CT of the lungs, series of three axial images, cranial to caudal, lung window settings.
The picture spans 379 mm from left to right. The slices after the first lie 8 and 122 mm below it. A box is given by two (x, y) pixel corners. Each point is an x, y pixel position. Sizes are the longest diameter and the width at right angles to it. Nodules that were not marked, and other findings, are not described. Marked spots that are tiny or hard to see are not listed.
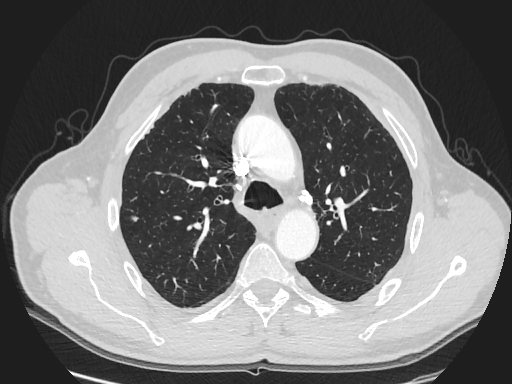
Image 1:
A pulmonary nodule is seen in the upper zone of the right lung, subpleural; it measures about 0.6 x 0.4 cm on this slice. Position: (131, 216)-(139, 221).
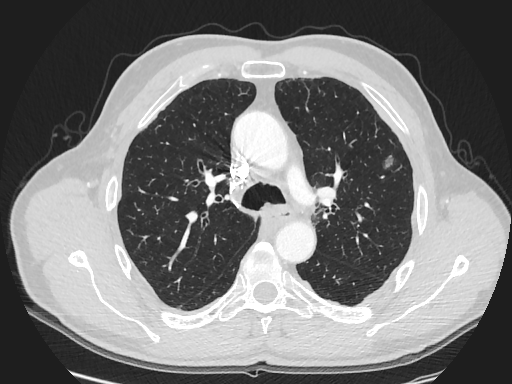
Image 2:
A pulmonary nodule is seen in the left upper zone, peripheral; it measures about 1.0 x 0.6 cm on this slice. Distance to the pleura is about 9 mm. Its bounding box is (385, 156)-(393, 167).
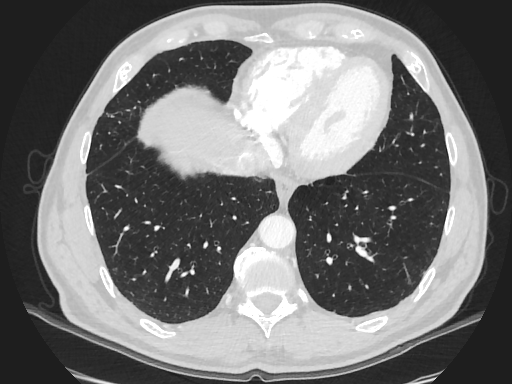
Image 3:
This slice shows a pulmonary nodule of about 0.3 x 0.2 cm in the basal zone of the right lung, anteriorly, close to the pleura. Location on the image: (112, 116).
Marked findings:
These slices show multiple nodules in both lungs.